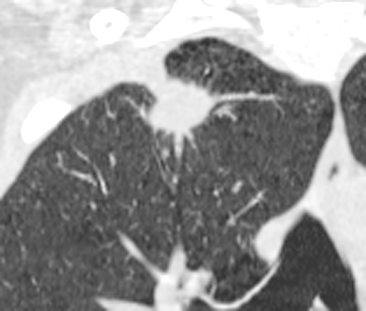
Chest CT, coronal reformat, magnified, lung window settings.
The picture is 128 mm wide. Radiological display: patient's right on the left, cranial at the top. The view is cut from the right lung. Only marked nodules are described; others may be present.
- Findings: A solid pulmonary nodule is seen in the right lung; it measures about 29 by 20 mm on this plane.
- Impression: Right lung: solid pulmonary nodule, 29 mm.